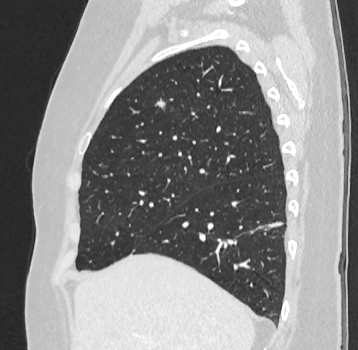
Thoracic CT, sagittal reconstruction, lung window (level -500, width 1500 HU).
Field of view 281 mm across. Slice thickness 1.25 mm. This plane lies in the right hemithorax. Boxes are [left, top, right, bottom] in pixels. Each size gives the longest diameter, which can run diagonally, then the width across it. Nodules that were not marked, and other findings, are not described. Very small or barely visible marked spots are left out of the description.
{"findings": "Ovoid solid pulmonary nodule in the right upper zone, about 7 by 5 mm.", "position": "It lies within [158, 100, 165, 106].", "impression": "Solid pulmonary nodule in the upper zone of the right lung, 7 mm."}